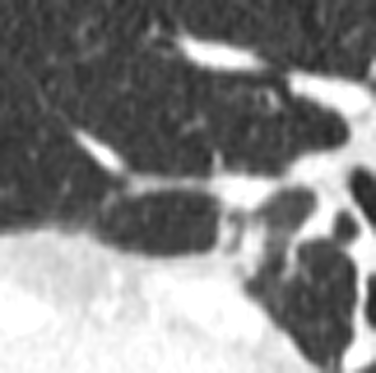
CT of the lungs, targeted sagittal reformatted image, lung window settings.
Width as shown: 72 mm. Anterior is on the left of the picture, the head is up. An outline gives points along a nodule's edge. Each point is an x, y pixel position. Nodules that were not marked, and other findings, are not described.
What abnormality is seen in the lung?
This plane shows a solid lesion of about 11 x 7 mm in the lung.
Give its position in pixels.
Its outline runs through 219,229 219,243 242,256 269,252 266,226.